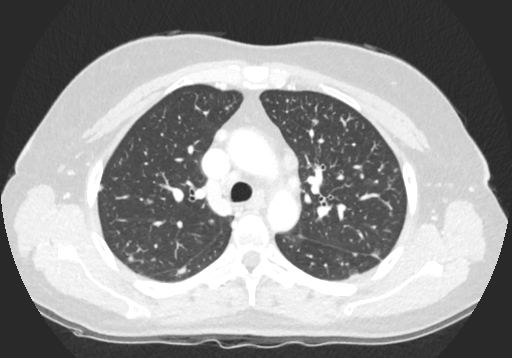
CT of the chest, axial slice at the level of the upper lung zones, lung window (level -550, width 1400 HU).
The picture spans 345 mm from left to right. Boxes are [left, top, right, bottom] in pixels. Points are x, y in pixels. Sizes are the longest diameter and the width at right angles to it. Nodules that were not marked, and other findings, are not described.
Six nodules are seen on this slice. (1) Pulmonary nodule, 4 mm, in the upper zone of the right lung, against the costal pleura, at (101, 187). (2) 5 x 3 mm pulmonary nodule in the right upper zone, posterior, at (131, 258). (3) Pulmonary nodule, 10 x 7 mm, in the right upper lung, posterior, peripheral, within [177, 263, 188, 275]. (4) Pulmonary nodule, 6 x 4 mm, in the upper zone of the right lung, within [208, 218, 215, 224]. (5) Pulmonary nodule, 4 mm, in the upper zone of the left lung, anteriorly, surrounded by aerated lung, within [312, 119, 318, 124]. (6) Pulmonary nodule, 3 mm, in the left upper lung, posterior, at (354, 254).